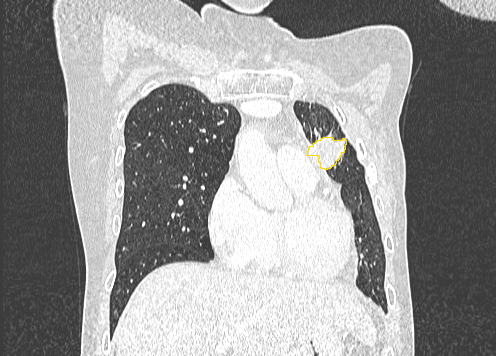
CT of the chest with intravenous contrast, coronal reformat, lung window settings.
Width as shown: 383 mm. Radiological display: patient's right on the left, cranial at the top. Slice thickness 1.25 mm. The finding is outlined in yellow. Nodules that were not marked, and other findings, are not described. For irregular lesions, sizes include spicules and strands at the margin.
Findings: An irregularly shaped solid mass is seen in the left lung; it measures about 3.1 x 2.3 cm on this plane. It is of uniform soft-tissue density and hides the vessels within it.